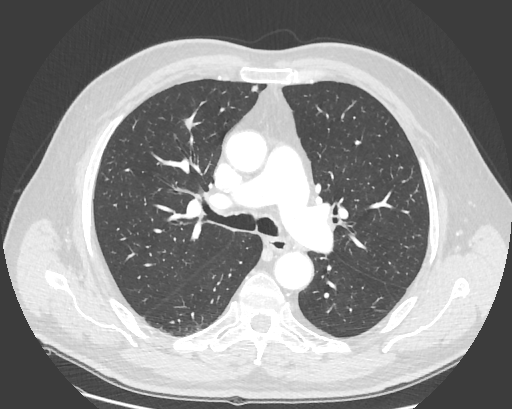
Chest CT, contrast-enhanced, axial slice, lung window settings.
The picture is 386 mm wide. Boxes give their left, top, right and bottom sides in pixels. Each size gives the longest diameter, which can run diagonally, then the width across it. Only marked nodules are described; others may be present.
Findings: This slice shows two pulmonary nodules. (1) Solid nodule, 0.9 x 0.6 cm, in the right lung, anteriorly, surrounded by aerated lung, within left=185, top=119, right=192, bottom=130. (2) Solid nodule, 0.7 x 0.5 cm, anterior, in contact with the chest wall pleura, within left=252, top=85, right=258, bottom=92.
Impression: Multiple pulmonary nodules, up to 0.9 cm here.